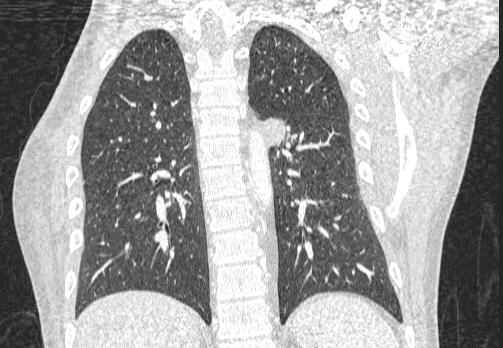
Thoracic CT with intravenous contrast, coronal reformat, lung window.
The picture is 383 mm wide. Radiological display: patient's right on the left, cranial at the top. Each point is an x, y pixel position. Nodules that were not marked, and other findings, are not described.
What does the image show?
There is a rounded solid lung nodule in the left mid zone, measuring about 21 by 18 mm.
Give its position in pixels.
Location on the image: (275, 130).